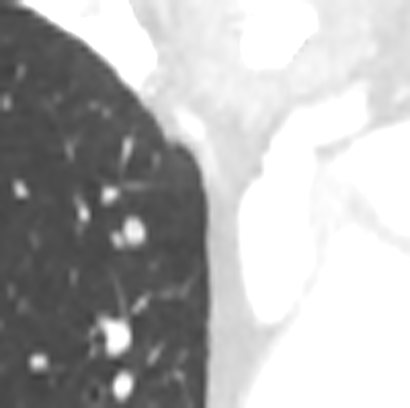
CT of the chest, magnified coronal reformat, lung window.
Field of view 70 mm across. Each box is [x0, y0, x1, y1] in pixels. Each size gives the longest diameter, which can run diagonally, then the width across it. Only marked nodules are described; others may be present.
A nodule is seen in the lung; it measures about 5 mm on this plane. It lies within [122, 219, 146, 247].